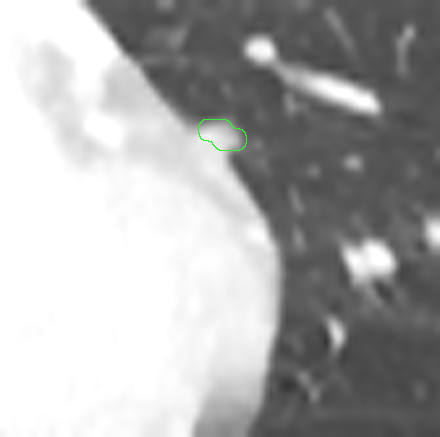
Thoracic CT, enlarged coronal reformat, lung window (level -600, width 1500 HU).
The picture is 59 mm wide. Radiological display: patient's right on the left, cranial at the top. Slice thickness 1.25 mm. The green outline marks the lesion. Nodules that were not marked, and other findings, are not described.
This plane shows a nodule of about 0.6 x 0.4 cm in the lung.